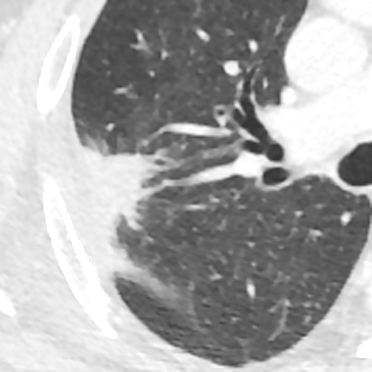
Thoracic CT, targeted axial image, lung window.
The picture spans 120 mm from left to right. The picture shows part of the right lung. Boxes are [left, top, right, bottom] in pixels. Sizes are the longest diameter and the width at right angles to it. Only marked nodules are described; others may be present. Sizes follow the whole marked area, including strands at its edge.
Findings: There is a solid mass in the right lung, in contact with the chest wall pleura, measuring about 48 by 33 mm. Its bounding box is [79, 134, 176, 275].